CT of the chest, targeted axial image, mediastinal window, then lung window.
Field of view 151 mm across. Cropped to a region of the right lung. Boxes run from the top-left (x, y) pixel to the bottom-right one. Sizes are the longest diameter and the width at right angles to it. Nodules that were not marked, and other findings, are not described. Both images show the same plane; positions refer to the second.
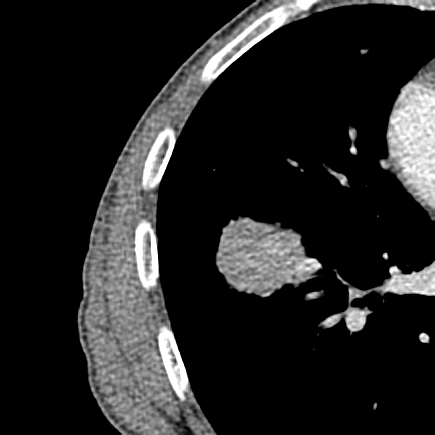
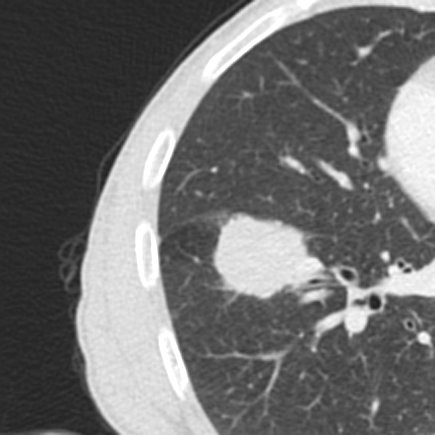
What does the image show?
A solid mass is seen in the right lung, surrounded by aerated lung; it measures about 3.7 x 3.0 cm on this slice.
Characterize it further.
It is dense throughout, with no ground-glass part. On the soft-tissue window it remains visible, about 60 HU.
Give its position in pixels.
Position: (215, 213) to (318, 300).